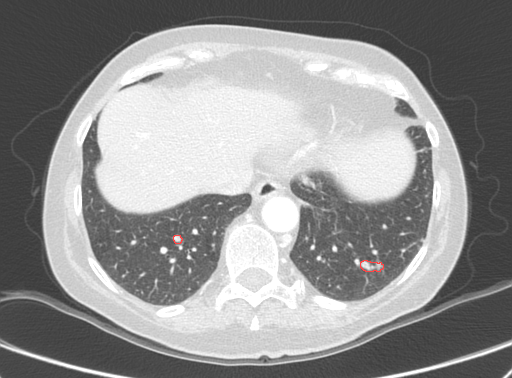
Chest CT, axial image, lung window settings.
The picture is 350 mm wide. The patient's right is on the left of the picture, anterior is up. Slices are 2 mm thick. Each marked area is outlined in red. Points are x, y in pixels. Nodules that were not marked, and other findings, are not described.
FINDINGS: Two nodules are seen on this slice. (1) Pulmonary nodule, 5 mm, in the lower zone of the right lung, surrounded by aerated lung, at (177, 239). (2) Solid pulmonary nodule, 15 x 7 mm, in the left lower lobe, posteriorly, at (367, 266).
Impression: Multiple pulmonary nodules in both lungs, up to 15 mm here.